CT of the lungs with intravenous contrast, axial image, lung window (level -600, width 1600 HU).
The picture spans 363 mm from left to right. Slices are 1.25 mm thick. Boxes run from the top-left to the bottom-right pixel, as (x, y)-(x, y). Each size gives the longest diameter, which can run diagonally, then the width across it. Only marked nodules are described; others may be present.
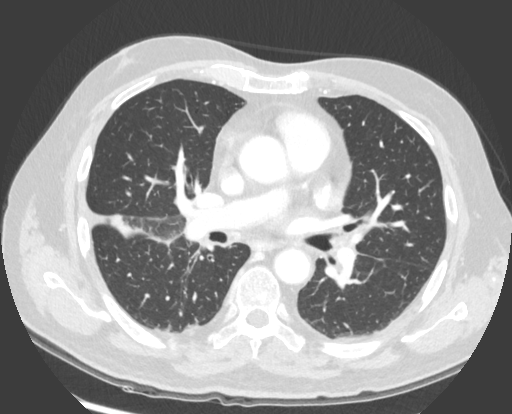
Description: There is a solid nodule in the right lung, peripheral, measuring about 26 by 15 mm. Position: (108, 215)-(142, 239).